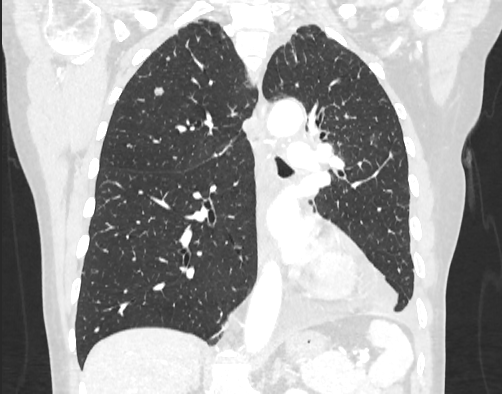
CT of the lungs, contrast-enhanced, coronal reformatted image, lung window settings.
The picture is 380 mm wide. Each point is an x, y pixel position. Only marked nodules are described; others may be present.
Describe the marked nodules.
There are two pulmonary nodules on this plane. (1) 9 x 7 mm nodule in the right upper lobe, at (160, 91). (2) 4 mm nodule in the right upper lung, at (168, 57).